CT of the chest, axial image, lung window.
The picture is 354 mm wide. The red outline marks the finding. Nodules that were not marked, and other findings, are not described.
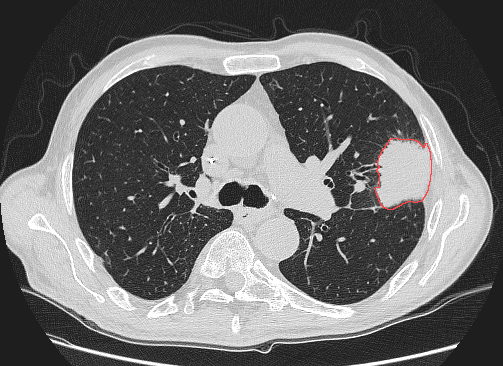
This slice shows a solid mass of about 53 by 42 mm in the left lung, in contact with the chest wall pleura.